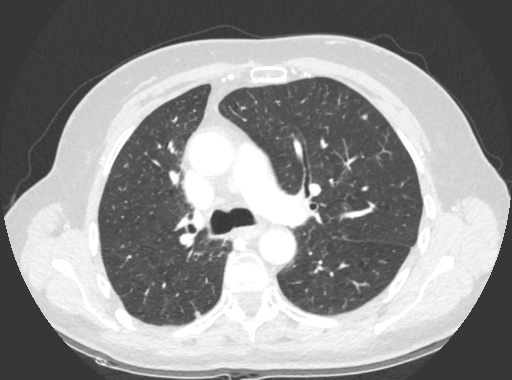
CT of the lungs, contrast-enhanced, transverse slice, lung window.
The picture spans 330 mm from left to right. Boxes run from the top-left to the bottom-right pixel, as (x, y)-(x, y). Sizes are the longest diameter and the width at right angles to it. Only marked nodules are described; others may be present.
- Findings: This slice shows two pulmonary nodules. (1) 5 mm lung nodule in the right lung, posteriorly, within (195, 311)-(201, 317). (2) 4 mm lung nodule in the left lung, anteriorly, peripheral, within (361, 114)-(367, 120).
- Impression: Multiple pulmonary nodules in both lungs, up to 5 mm here.